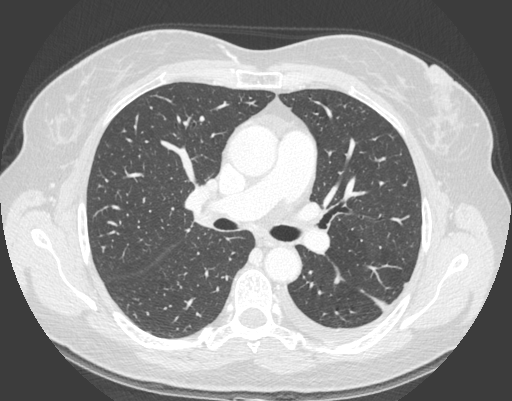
Thoracic CT with intravenous contrast, axial slice, lung window (level -600, width 1600 HU).
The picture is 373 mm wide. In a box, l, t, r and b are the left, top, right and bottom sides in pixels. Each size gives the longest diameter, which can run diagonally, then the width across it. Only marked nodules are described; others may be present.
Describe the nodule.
This slice shows a nodule of about 6 mm in the left mid zone, posteriorly, away from the chest wall.
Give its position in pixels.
Its bounding box is l=334, t=277, r=340, b=284.